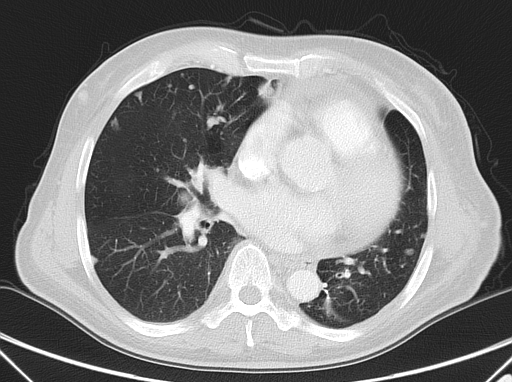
Chest CT, contrast-enhanced, transverse slice, lung window.
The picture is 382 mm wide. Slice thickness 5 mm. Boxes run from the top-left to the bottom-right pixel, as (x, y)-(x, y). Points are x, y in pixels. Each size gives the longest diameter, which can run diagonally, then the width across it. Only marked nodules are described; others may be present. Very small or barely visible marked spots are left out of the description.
{"findings": "This slice shows at least seven nodules. (1) Nodule, 7 x 5 mm, in the right lung, posterior, abutting the pleura, within (90, 256)-(97, 264). (2) Nodule, 8 x 6 mm, in the right lung, anteriorly, within (110, 117)-(118, 127). (3) 6 x 4 mm nodule in the right lung, anteriorly, within (134, 92)-(142, 97). (4) 5 mm nodule in the right lung, anterior, subpleural, at (170, 84). (5) Nodule, 9 mm, in the right lung, anteriorly, within (207, 117)-(217, 127). (6) Nodule, 8 x 6 mm, in the left lung, peripheral, within (406, 249)-(415, 256). (7) Nodule, 5 mm, in the left lung, abutting the pleura, at (424, 235).", "impression": "Multiple pulmonary nodules in both lungs, up to 9 mm here."}